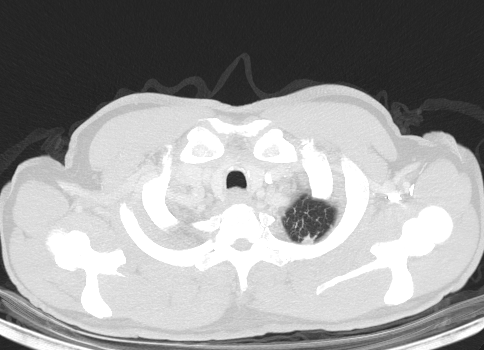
Thoracic CT with intravenous contrast, 11 mm axial MIP, lung window settings.
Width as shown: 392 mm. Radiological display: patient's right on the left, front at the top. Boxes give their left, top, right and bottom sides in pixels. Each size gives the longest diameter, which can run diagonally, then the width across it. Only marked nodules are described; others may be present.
On this image: A solid nodule is seen in the left apical zone, posterior; it measures about 12 by 11 mm on this projection. It lies within left=301, top=233, right=314, bottom=247.
Impression: Left apical zone: solid nodule, 12 mm.